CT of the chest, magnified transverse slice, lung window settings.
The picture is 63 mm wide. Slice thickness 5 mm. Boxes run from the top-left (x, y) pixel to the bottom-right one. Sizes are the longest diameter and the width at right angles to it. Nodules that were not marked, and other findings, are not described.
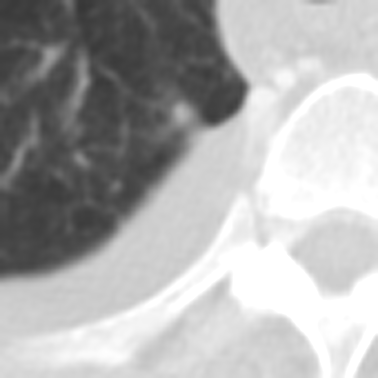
A nodule is seen in the lung; it measures about 6 mm on this slice. Its bounding box is (169, 102) to (199, 132).